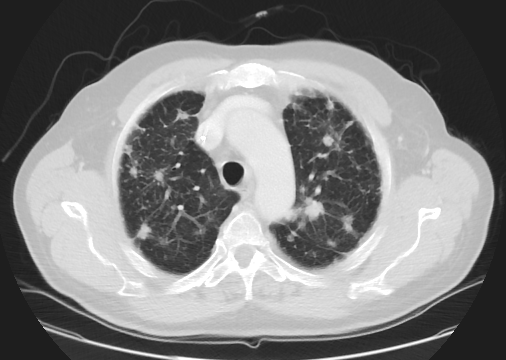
Thoracic CT, contrast-enhanced, axial slice, lung window.
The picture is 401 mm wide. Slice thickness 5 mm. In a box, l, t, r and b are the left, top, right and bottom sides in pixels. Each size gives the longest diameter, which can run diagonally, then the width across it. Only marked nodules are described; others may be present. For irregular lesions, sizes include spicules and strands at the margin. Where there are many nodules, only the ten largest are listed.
This slice shows at least 12 lesions. (1) 11 by 8 mm lung nodule in the right upper lung, abutting the pleura, within l=125, t=144, r=134, b=157. (2) 9 by 6 mm lung nodule in the right upper zone, within l=129, t=168, r=137, b=178. (3) Lung nodule, 18 by 15 mm, in the upper zone of the right lung, posteriorly, peripheral, within l=136, t=219, r=153, b=241. (4) Lung nodule, 12 by 9 mm, in the right upper lung, away from the chest wall, within l=155, t=169, r=164, b=183. (5) 15 by 10 mm lung nodule in the upper zone of the right lung, anterior, within l=173, t=109, r=191, b=120. (6) Irregular mass or group of merging nodules, 32 by 21 mm, in the left upper zone, within l=286, t=197, r=323, b=228. (7) Lung nodule, 9 mm, in the left upper zone, anteriorly, within l=323, t=136, r=333, b=145. (8) Lung nodule, 8 mm, in the left upper zone, anterior, within l=326, t=100, r=334, b=110. (9) 8 by 4 mm lung nodule in the upper zone of the left lung, posterior, subpleural, within l=327, t=240, r=336, b=245. (10) Lung nodule, 16 by 13 mm, in the left upper zone, posteriorly, subpleural, within l=341, t=214, r=353, b=232.